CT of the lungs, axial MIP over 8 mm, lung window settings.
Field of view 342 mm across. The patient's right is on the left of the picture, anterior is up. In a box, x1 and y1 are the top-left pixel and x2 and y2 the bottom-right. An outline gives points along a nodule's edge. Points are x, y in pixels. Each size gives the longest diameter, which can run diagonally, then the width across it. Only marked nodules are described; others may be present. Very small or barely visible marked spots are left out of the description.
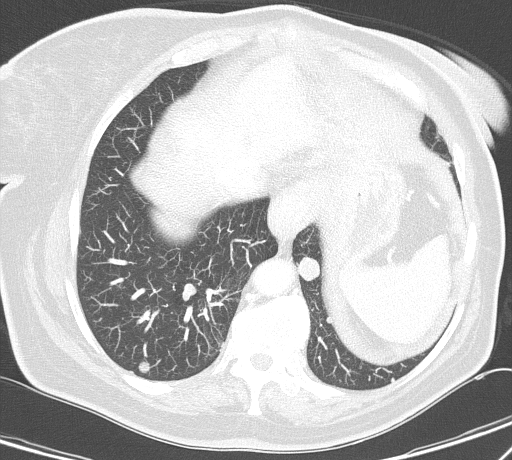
At least two nodules are seen on this projection. (1) Solid nodule, 0.9 x 0.8 cm, in the right basal lung, posteriorly, within x1=138 y1=362 x2=150 y2=373. (2) Solid nodule, 1.8 x 1.6 cm, in the left basal zone, outline 303,257 298,268 299,274 306,281 313,281 320,275 319,263 313,258 307,256.